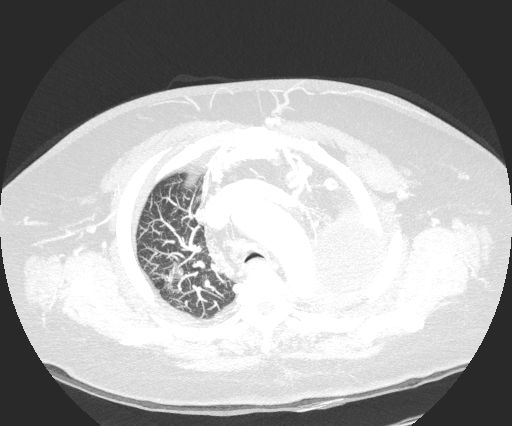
CT of the chest, contrast-enhanced, axial MIP over 11 mm, lung window.
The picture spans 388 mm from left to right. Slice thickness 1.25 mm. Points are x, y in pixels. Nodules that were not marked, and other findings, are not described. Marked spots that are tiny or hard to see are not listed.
This projection shows an oval solid nodule of about 14 by 10 mm in the lung. It lies at (200, 216).